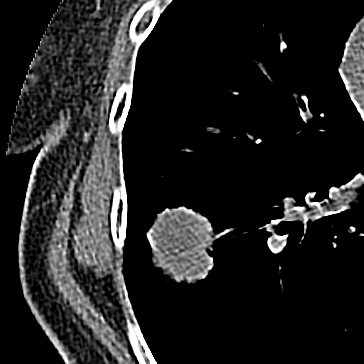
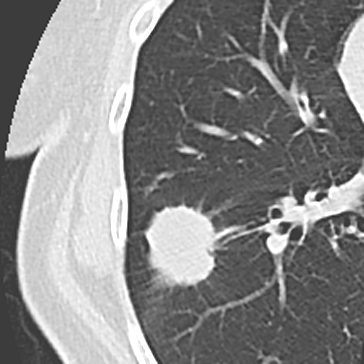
CT of the lungs, targeted axial image, shown in a soft-tissue window and a lung window.
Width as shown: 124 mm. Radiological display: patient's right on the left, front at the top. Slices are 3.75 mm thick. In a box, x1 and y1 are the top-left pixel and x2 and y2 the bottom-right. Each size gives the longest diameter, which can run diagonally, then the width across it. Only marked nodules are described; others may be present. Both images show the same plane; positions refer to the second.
Findings: This slice shows a solid mass of about 2.8 x 2.5 cm in the lung, subpleural. It is dense throughout, with no ground-glass part. It is of soft-tissue attenuation, about 20 HU. Distance to the pleura is about 6 mm. Position: x1=146 y1=208 x2=214 y2=287.